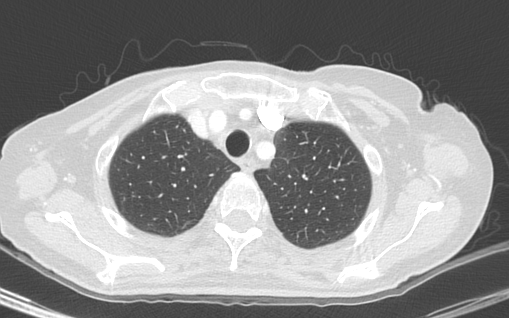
CT of the chest with intravenous contrast, transverse slice, lung window.
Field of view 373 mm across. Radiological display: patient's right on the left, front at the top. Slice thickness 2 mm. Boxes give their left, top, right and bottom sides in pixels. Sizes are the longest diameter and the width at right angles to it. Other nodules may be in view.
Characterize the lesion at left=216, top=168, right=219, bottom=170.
Nodule in the right upper lobe, about 0.3 x 0.2 cm.